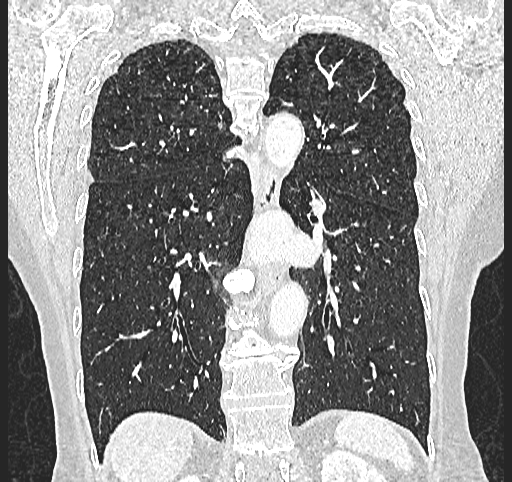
Chest CT, coronal reformat, lung window (level -500, width 1500 HU).
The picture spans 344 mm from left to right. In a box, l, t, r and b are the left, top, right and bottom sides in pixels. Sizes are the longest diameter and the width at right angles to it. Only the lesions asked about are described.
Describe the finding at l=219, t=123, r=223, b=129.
Nodule in the right upper lung, about 5 x 3 mm.